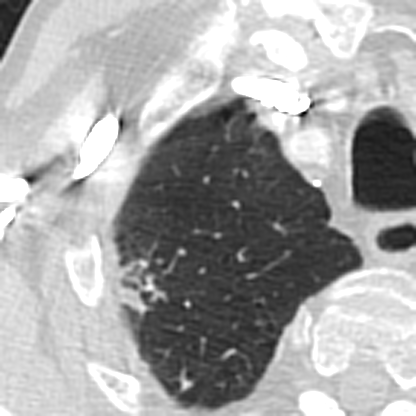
Chest CT, series of four magnified axial images, cranial to caudal, lung window.
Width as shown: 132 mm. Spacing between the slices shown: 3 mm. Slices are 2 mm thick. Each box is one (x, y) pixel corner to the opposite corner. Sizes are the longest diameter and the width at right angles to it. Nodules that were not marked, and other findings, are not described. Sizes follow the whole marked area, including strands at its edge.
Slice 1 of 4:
Solid nodule in the lung, about 1.0 x 0.5 cm. Its bounding box is (122, 286) to (144, 310).
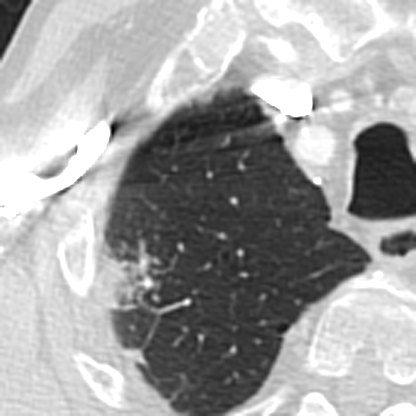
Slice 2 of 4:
A solid nodule is seen in the lung, abutting the pleura; it measures about 1.9 x 1.3 cm on this slice. It is of uniform soft-tissue density and hides the vessels within it. Position: (105, 249) to (143, 304).
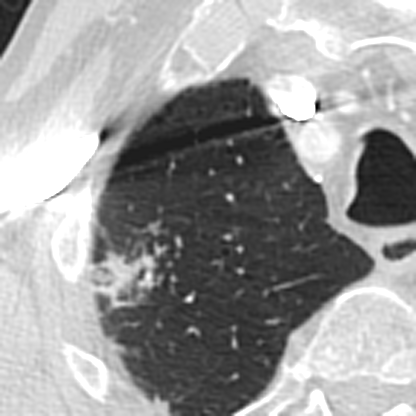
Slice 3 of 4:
This slice shows an irregular nodule or cluster of touching nodules of about 1.6 x 1.2 cm in the lung. It lies within (103, 253) to (153, 293).
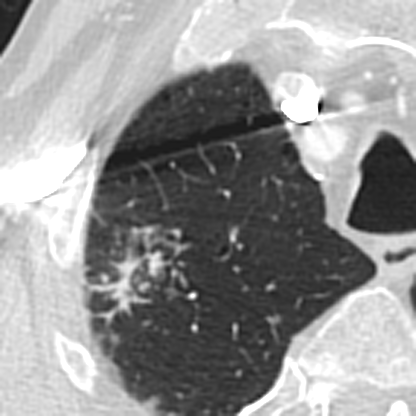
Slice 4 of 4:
At least two nodules are seen on this slice. (1) Irregular nodule or cluster of touching nodules, 1.6 x 0.7 cm, within (113, 256) to (138, 306). (2) 0.8 x 0.6 cm solid nodule, within (146, 253) to (162, 275).
Impression: These slices show multiple nodules.